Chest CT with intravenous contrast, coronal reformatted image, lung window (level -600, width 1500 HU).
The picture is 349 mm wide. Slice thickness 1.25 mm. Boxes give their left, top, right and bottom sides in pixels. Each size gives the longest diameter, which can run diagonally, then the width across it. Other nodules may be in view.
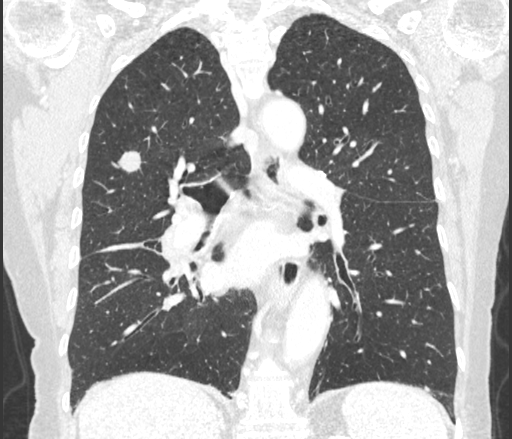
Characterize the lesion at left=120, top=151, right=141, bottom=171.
Solid lung nodule in the right lung, about 16 by 14 mm. It is dense throughout, with no ground-glass part.